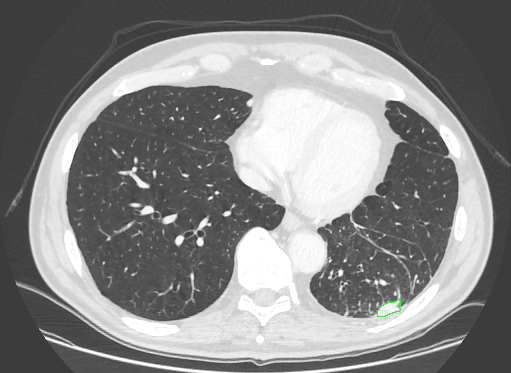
CT of the chest, contrast-enhanced, transverse slice, lung window settings.
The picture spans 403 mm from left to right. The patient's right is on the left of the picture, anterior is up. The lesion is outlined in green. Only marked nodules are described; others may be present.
This slice shows a solid lesion of about 2.0 x 1.0 cm in the left basal zone, posteriorly, against the costal pleura.